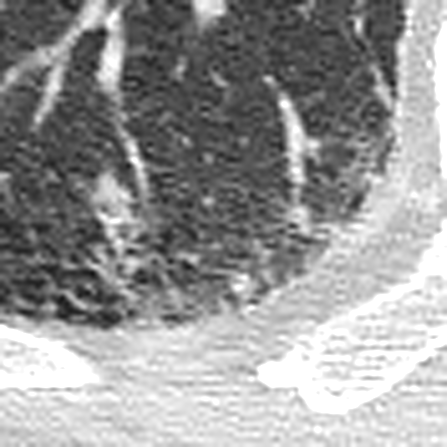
Chest CT, magnified axial image, lung window.
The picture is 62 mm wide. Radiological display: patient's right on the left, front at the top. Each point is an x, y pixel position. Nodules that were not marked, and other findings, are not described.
Findings: This slice shows three pulmonary nodules. (1) Solid nodule, 0.8 x 0.5 cm, at (114, 200). (2) 0.4 x 0.4 cm nodule, at (243, 285). (3) Nodule, 0.4 x 0.3 cm, at (299, 220).
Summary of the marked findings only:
Three pulmonary nodules, the largest 0.8 cm on this slice.